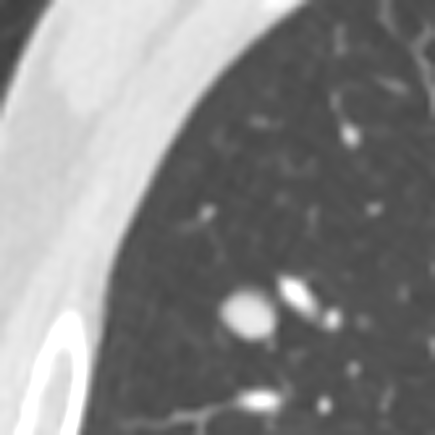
CT of the lungs, enlarged transverse slice, lung window (level -600, width 1600 HU).
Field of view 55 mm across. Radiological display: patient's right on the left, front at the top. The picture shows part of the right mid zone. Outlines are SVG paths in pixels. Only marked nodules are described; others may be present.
Description: There is a solid nodule in the right mid lung, measuring about 8 by 6 mm. Its outline runs through M222 304L231 333L246 340L276 333V316L254 289Z.